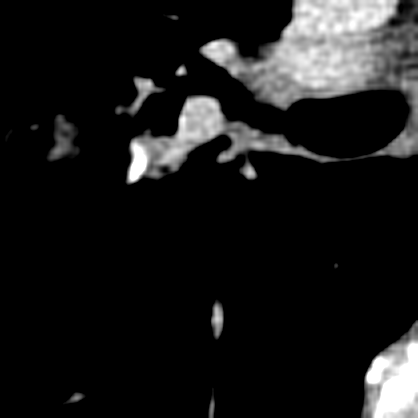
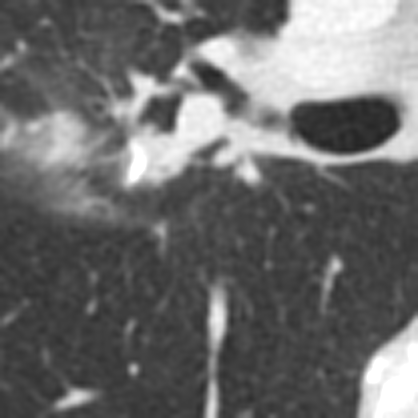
CT of the lungs, magnified axial image, shown in a soft-tissue window and a lung window.
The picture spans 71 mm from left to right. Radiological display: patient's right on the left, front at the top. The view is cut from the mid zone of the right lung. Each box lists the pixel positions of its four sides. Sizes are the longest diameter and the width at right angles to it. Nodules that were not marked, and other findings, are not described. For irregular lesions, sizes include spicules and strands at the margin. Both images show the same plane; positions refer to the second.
Two nodules are seen on this slice. (1) Solid pulmonary nodule, 19 x 12 mm, in the right lung, within left=24, top=113, right=99, bottom=216. (2) 10 x 10 mm solid lesion in the right mid lung, within left=145, top=126, right=192, bottom=184.